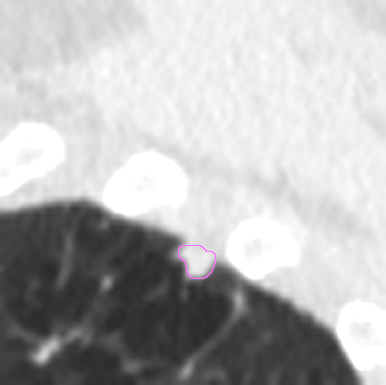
Thoracic CT, magnified sagittal reconstruction, lung window settings.
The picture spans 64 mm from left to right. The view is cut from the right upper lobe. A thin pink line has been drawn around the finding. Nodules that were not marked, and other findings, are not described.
Description: This plane shows a solid nodule of about 6 mm in the right upper lobe. It is dense throughout, with no ground-glass part.